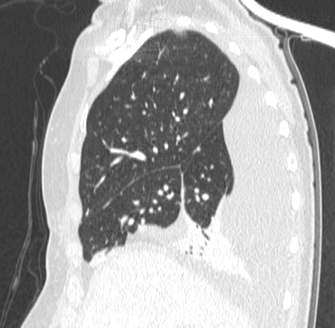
CT of the lungs, sagittal reconstruction, lung window settings.
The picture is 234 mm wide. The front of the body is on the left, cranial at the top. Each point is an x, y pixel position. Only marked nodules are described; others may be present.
- Findings: Nodule in the lung, posterior, about 4 mm.
- Position: (198, 149).
- Impression: 4 mm nodule in the lung.